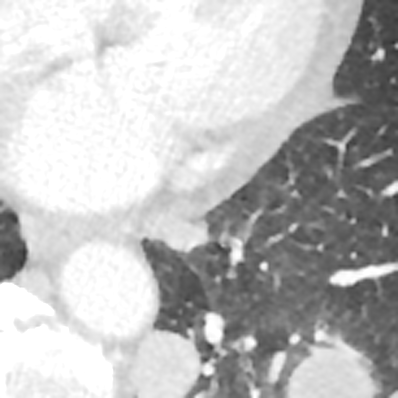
CT of the lungs, five enlarged axial slices from top to bottom, lung window.
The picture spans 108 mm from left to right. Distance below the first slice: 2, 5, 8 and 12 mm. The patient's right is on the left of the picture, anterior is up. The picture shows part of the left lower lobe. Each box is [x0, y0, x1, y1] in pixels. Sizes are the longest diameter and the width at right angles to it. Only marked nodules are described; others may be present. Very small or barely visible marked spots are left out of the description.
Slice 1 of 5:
Solid nodule in the left lower lobe, about 12 x 10 mm. It is larger on the slices below. Its bounding box is [164, 219, 209, 254].
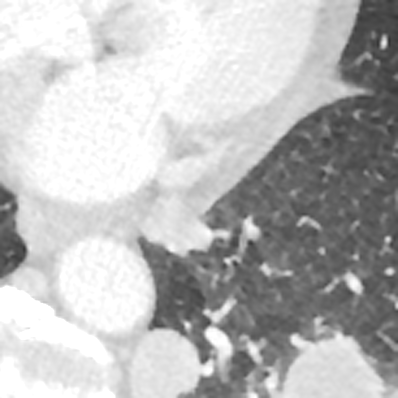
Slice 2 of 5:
There is a solid nodule in the left lower lobe, measuring about 19 x 15 mm. Its bounding box is [143, 198, 210, 254].
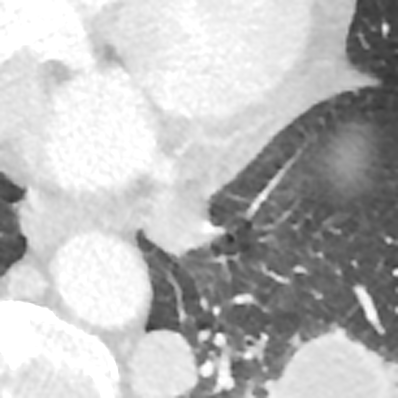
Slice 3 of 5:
A solid nodule is seen in the left lower lobe; it measures about 20 x 17 mm on this slice. It is dense throughout, with no ground-glass part. It lies within [151, 192, 217, 256].
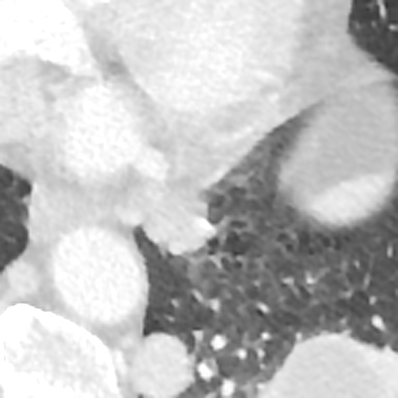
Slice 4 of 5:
Solid nodule in the left lower lobe, about 19 x 15 mm. Location on the image: [148, 193, 210, 256].
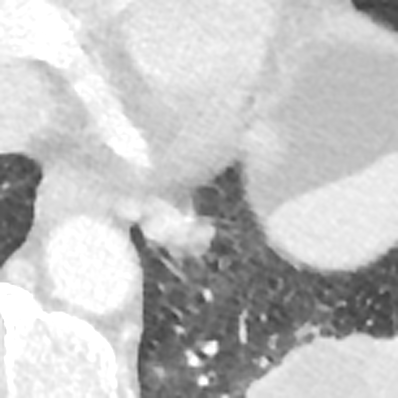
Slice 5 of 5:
A solid nodule is seen in the left lower lobe; it measures about 12 x 10 mm on this slice. This slice passes near its lower edge. It lies within [174, 224, 215, 259].
Summary: Solid nodule in the left lower lobe, up to 20 mm on these images.